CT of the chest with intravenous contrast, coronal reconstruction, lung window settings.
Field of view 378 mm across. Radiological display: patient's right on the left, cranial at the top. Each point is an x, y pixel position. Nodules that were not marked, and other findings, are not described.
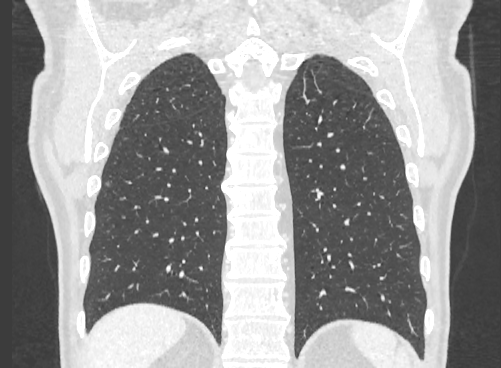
FINDINGS: A pure ground-glass nodule is seen in the mid zone of the right lung; it measures about 0.5 x 0.4 cm on this plane. It is hazy and does not hide the vessels running through it. Location on the image: (109, 184).